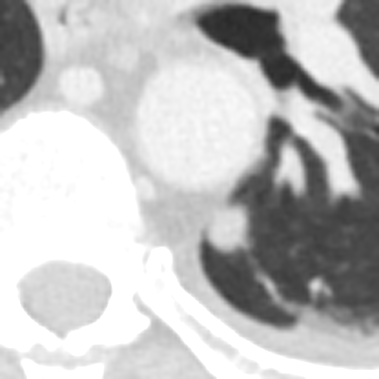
CT of the chest, six enlarged axial slices from top to bottom, lung window.
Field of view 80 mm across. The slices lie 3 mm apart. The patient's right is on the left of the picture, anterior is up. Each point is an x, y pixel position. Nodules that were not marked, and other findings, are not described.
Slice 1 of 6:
There is a solid nodule in the lung, measuring about 9 mm. It is larger on the slices below. Position: (226, 226).
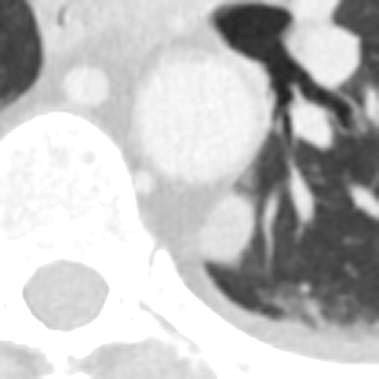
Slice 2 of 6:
Solid nodule in the lung, abutting the mediastinal or hilar structures, about 15 by 10 mm. It is of uniform soft-tissue density and hides the vessels within it.
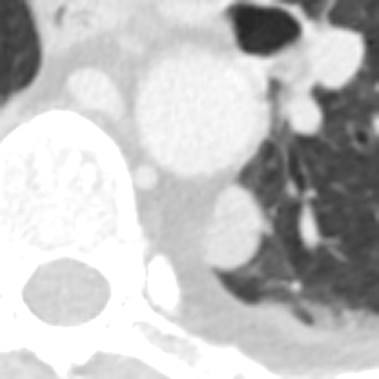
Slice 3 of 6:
This slice shows an oval solid nodule of about 17 by 12 mm in the lung, against the mediastinum or hilum.
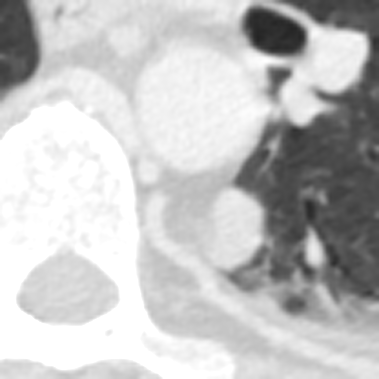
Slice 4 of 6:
This slice shows a solid nodule of about 16 by 12 mm in the lung, against the mediastinum or hilum.
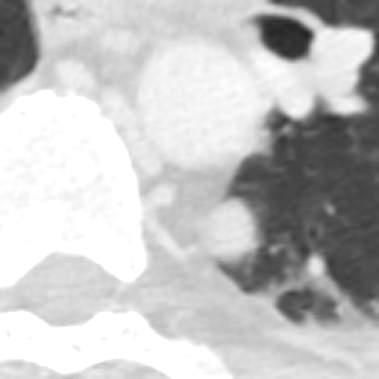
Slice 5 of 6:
There is a solid nodule in the lung, measuring about 12 by 12 mm.
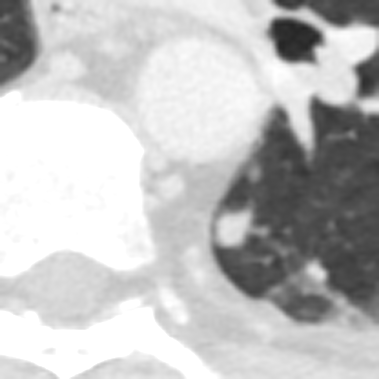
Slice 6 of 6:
This slice shows a solid nodule of about 8 by 6 mm in the lung. This slice passes near its lower edge. Position: (232, 231).
Impression: Solid nodule in the lung. It measures 17 by 12 mm on its widest slice and 19 mm from top to bottom, volume about 1.7 mL.